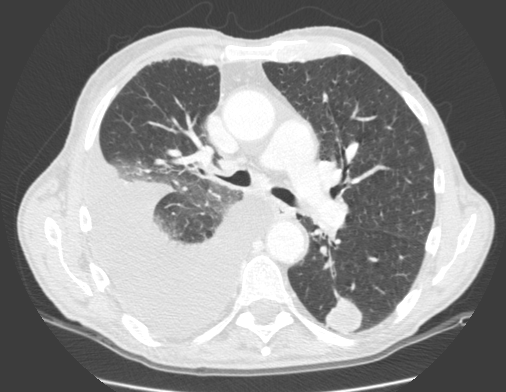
Thoracic CT, transverse slice, lung window.
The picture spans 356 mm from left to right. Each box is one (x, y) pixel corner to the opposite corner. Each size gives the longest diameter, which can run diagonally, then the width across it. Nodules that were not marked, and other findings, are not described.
Rounded solid mass in the left lung, posterior, abutting the pleura, about 2.7 x 2.6 cm. It is dense throughout, with no ground-glass part. Location on the image: (326, 296) to (362, 333).